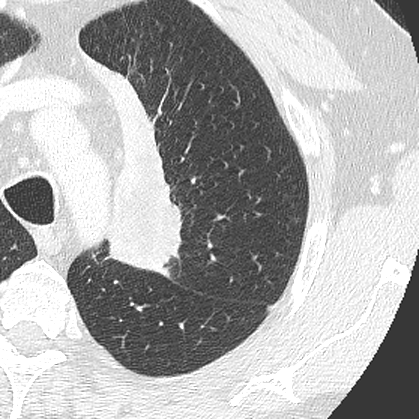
CT of the chest, targeted axial slice, lung window (level -600, width 1500 HU).
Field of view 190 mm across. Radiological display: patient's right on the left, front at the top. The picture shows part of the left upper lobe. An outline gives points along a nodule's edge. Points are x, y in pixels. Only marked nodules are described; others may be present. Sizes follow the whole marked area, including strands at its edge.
{"findings": "There is a solid mass in the left upper lobe, abutting the mediastinal or hilar structures, measuring about 108 x 38 mm.", "appearance": "It is of uniform soft-tissue density and hides the vessels within it.", "position": "Its outline runs through 86,54 90,71 114,99 126,144 125,168 117,184 110,227 110,256 170,277 166,266 178,253 179,216 164,183 152,129 132,85.", "impression": "Solid mass in the left upper lobe, 108 mm. A lung mass over 3 cm is treated as cancer until proven otherwise and usually needs PET/CT and tissue sampling."}